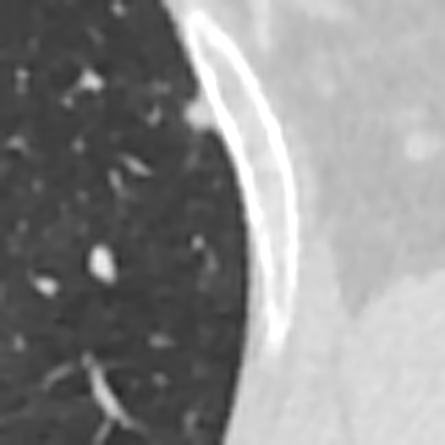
Thoracic CT, axial slice, magnified, lung window.
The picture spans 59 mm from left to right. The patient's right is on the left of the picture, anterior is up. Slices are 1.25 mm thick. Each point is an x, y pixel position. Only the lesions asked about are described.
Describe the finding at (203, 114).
Nodule, about 4 mm.